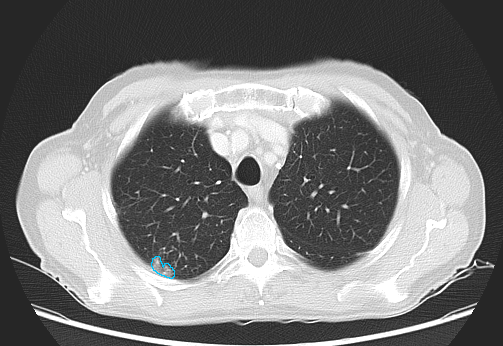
CT of the chest, transverse slice, lung window (level -500, width 1500 HU).
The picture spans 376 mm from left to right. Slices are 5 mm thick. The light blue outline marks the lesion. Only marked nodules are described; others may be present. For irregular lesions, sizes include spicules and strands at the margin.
Findings: There is an irregular nodule or cluster of touching nodules in the right upper lung, posteriorly, abutting the pleura, measuring about 2.0 x 0.9 cm.